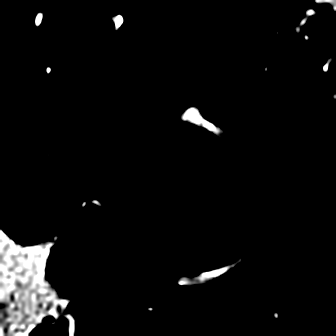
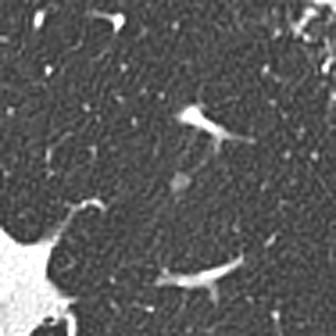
CT of the chest, magnified transverse slice, shown in a soft-tissue window and a lung window.
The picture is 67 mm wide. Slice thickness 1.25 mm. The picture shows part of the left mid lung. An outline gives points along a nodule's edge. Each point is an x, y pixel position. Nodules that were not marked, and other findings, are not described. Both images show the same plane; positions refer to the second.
FINDINGS: There is a nodule in the left mid zone, away from the chest wall, measuring about 0.5 x 0.4 cm. Outline: (191, 179) (179, 173) (172, 180) (172, 194) (191, 188).
IMPRESSION: Nodule in the mid zone of the left lung, 0.5 cm.